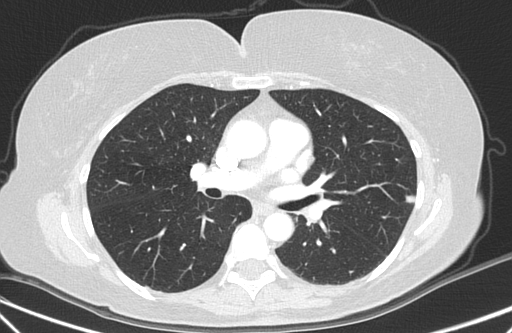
Thoracic CT with intravenous contrast, axial slice, lung window.
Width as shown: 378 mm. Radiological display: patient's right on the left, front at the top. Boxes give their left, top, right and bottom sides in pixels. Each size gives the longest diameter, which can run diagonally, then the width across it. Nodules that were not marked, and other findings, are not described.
Findings: A solid lung nodule is seen in the left mid lung, abutting the pleura; it measures about 0.8 x 0.7 cm on this slice. Position: left=406, top=195, right=415, bottom=203.
IMPRESSION: Mid zone of the left lung: solid lung nodule, mean diameter 0.8 cm.